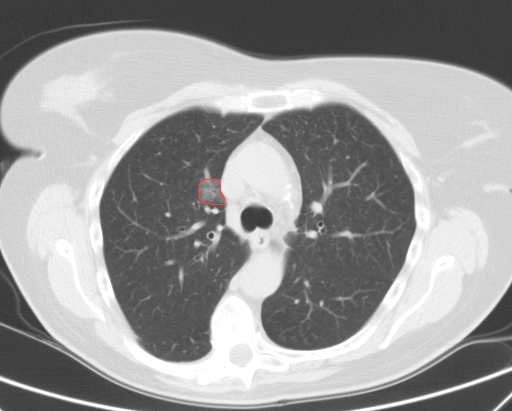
CT of the chest, axial slice, lung window.
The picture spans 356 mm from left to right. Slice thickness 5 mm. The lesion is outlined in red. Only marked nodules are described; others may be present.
This slice shows a nodule of about 21 by 18 mm in the right lung.